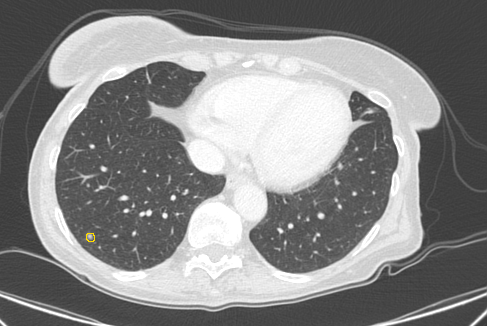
CT of the lungs, contrast-enhanced, axial image, lung window (level -600, width 1600 HU).
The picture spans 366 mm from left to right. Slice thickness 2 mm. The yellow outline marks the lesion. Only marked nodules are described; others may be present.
{"findings": "There is a nodule in the lower zone of the right lung, posterior, measuring about 0.6 x 0.5 cm."}